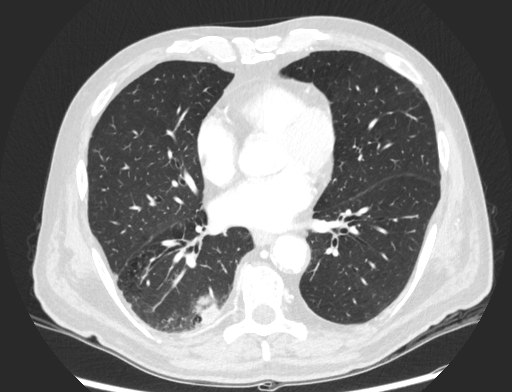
CT of the chest, transverse slice through the mid lungs, lung window settings.
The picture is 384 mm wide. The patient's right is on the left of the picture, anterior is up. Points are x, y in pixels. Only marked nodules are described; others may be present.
Findings: This slice shows a solid nodule of about 27 x 20 mm in the mid zone of the right lung, posteriorly. It is larger on the slices above. Location on the image: (206, 307).